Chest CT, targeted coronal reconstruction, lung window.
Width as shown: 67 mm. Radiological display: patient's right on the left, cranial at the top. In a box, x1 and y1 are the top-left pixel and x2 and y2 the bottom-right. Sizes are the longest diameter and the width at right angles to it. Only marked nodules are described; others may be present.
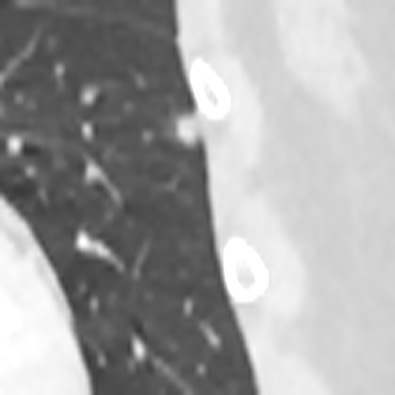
FINDINGS: There is a nodule in the lung, measuring about 6 mm. Position: x1=177 y1=117 x2=199 y2=145.
Summary: Nodule in the lung, 5 mm in average diameter.